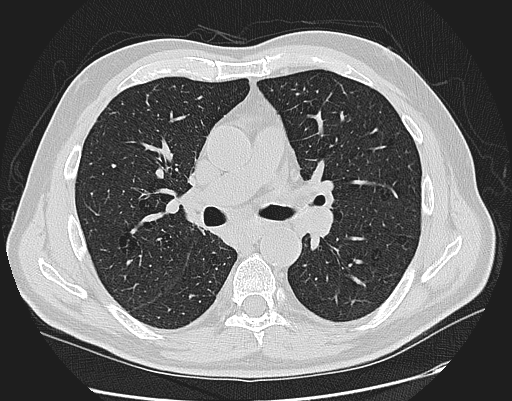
CT of the lungs, series of five axial images, cranial to caudal, lung window (level -450, width 1500 HU).
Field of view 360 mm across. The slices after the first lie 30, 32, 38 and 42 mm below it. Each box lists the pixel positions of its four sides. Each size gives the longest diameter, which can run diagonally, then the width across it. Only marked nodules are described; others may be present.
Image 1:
No nodule is marked on this slice.
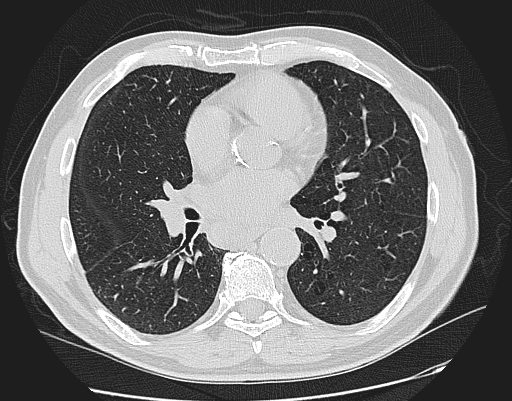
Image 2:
There is a solid mass in the right mid zone, measuring about 22 by 16 mm. Location on the image: left=160, top=207, right=184, bottom=237.
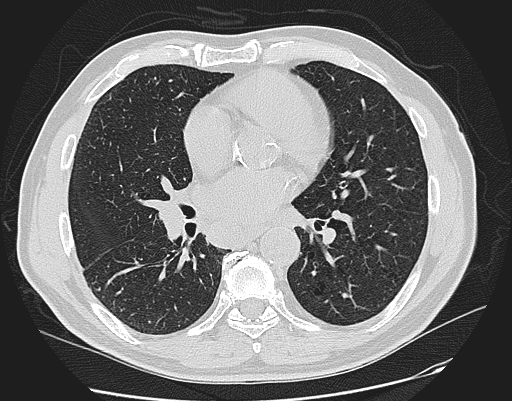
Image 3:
A solid mass is seen in the right mid lung, against the mediastinum or hilum; it measures about 27 by 16 mm on this slice. It is of uniform soft-tissue density and hides the vessels within it. Location on the image: left=160, top=203, right=182, bottom=240.
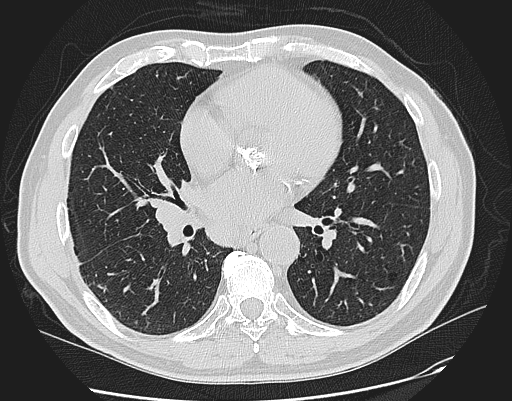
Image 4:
A solid mass is seen in the right mid lung, abutting the mediastinal or hilar structures; it measures about 30 by 21 mm on this slice. Position: left=156, top=202, right=189, bottom=243.
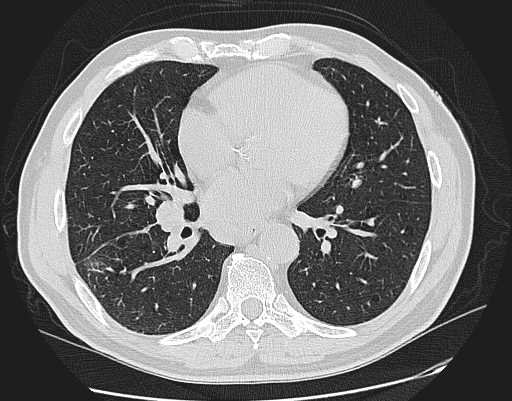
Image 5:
Solid mass in the mid zone of the right lung, against the mediastinum or hilum, about 25 by 20 mm. Its bounding box is left=156, top=202, right=185, bottom=234.
Summary: Solid mass in the mid zone of the right lung, up to 30 mm on these images.